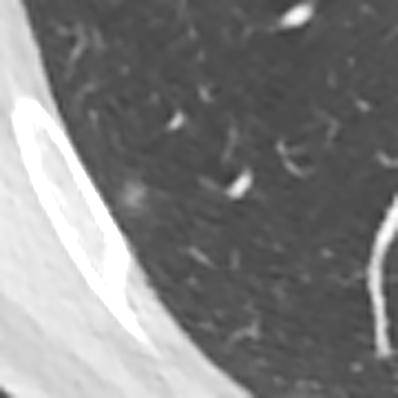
Thoracic CT, axial image, magnified, lung window.
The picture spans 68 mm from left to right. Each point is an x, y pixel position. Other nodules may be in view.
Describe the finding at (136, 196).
Pure ground-glass nodule, about 7 by 5 mm.